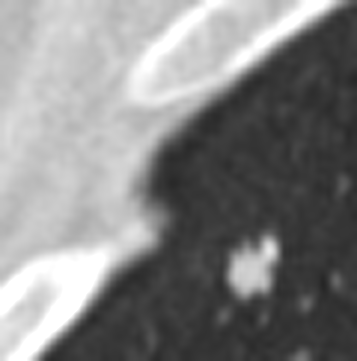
CT of the lungs, sagittal reformat, magnified, lung window.
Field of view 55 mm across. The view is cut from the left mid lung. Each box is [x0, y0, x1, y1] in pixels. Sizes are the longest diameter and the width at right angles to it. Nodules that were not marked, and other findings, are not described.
Description: Solid pulmonary nodule in the mid zone of the left lung, about 10 x 8 mm. It is dense throughout, with no ground-glass part. Position: [232, 239, 278, 289].
Summary: Mid zone of the left lung: solid pulmonary nodule, mean diameter 9 mm.